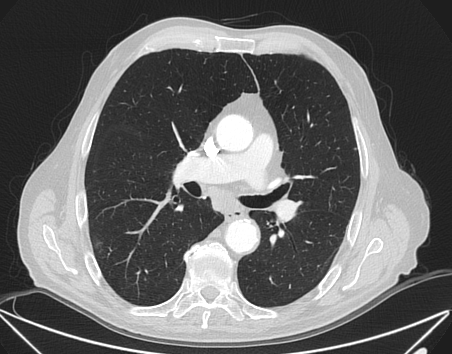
Chest CT, axial image through the mid lungs, lung window.
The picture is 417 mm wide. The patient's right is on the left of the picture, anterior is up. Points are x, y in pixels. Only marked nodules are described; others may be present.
FINDINGS: A nodule is seen in the left mid zone, abutting the pleura; it measures about 0.4 x 0.3 cm on this slice. Location on the image: (355, 148).
Summary: Left mid zone: nodule, mean diameter 0.3 cm.